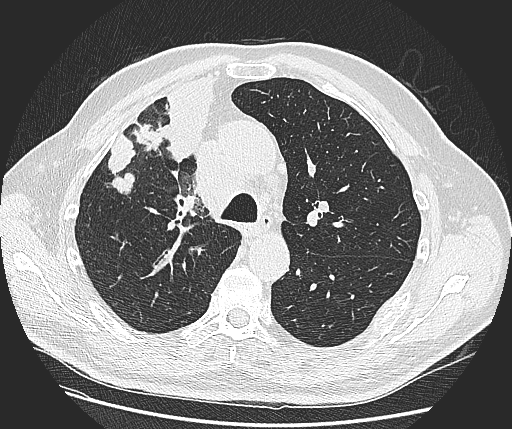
CT of the chest, transverse slice, lung window (level -550, width 1400 HU).
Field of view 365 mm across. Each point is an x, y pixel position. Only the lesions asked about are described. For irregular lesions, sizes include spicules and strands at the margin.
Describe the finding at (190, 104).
Solid mass in the right lung, anteriorly, about 107 x 50 mm.